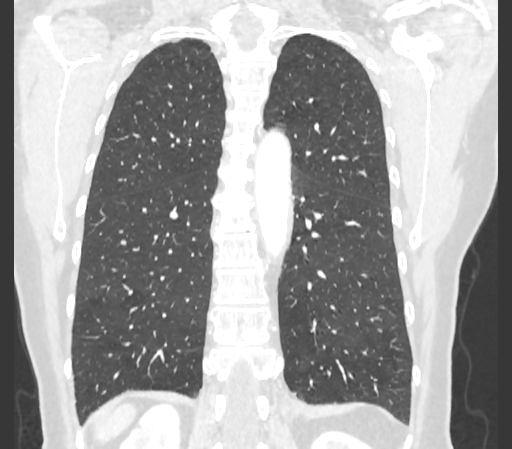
CT of the lungs with intravenous contrast, coronal reformatted image, lung window.
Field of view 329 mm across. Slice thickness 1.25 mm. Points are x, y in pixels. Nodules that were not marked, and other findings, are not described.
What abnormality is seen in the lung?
There is a nodule in the right mid lung, measuring about 4 mm.
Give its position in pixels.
Position: (123, 242).